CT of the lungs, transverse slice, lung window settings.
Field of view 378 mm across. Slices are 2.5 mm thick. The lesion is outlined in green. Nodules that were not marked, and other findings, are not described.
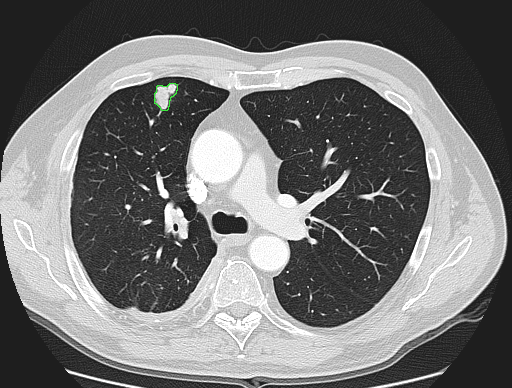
- Findings: This slice shows an irregularly shaped solid nodule of about 21 x 14 mm in the right lung, anterior, peripheral.
- Appearance: It is of uniform soft-tissue density and hides the vessels within it.
- Impression: Right lung: solid nodule, 21 mm.